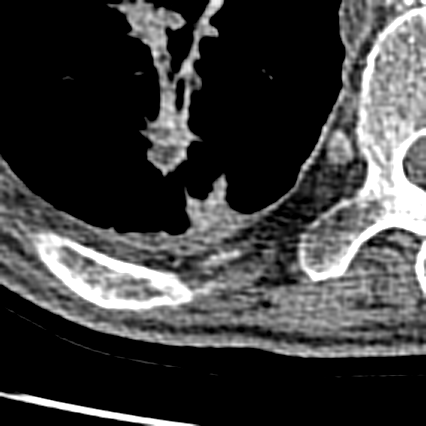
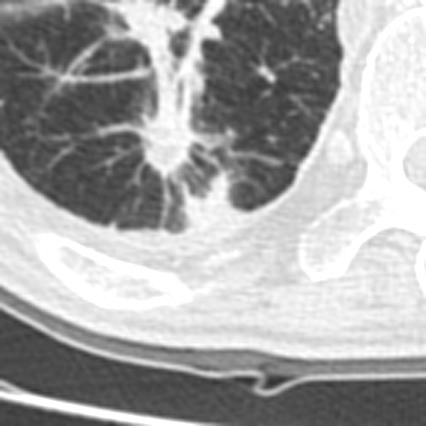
CT of the lungs, magnified transverse slice, mediastinal window, then lung window.
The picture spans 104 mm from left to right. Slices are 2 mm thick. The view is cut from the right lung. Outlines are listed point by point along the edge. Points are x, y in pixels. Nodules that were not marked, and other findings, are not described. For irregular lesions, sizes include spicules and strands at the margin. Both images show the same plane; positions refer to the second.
Description: Solid nodule in the right lung, about 24 x 16 mm. It is of uniform soft-tissue density and hides the vessels within it. It is of soft-tissue attenuation, about 50 HU. Its edge follows 192,85 182,108 178,86 172,85 164,91 161,114 143,117 149,141 146,162 159,175 174,172 189,160 188,144 203,137 188,129 197,106.
Conclusion: Right lung: solid nodule, 24 mm.